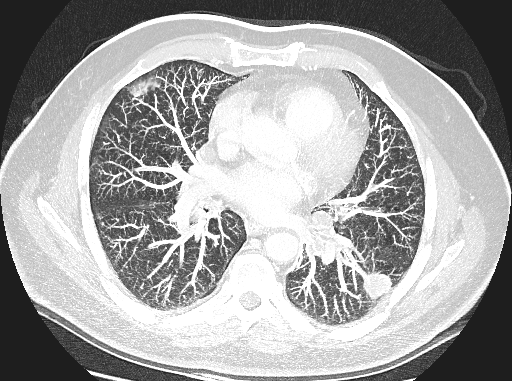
CT of the chest, axial MIP over 11 mm, lung window settings.
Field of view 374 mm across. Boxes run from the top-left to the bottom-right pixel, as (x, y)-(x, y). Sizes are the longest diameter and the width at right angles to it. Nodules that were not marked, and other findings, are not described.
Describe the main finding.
There is a solid nodule in the left mid zone, posterior, measuring about 2.5 x 2.2 cm.
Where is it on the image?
It lies within (361, 272)-(393, 304).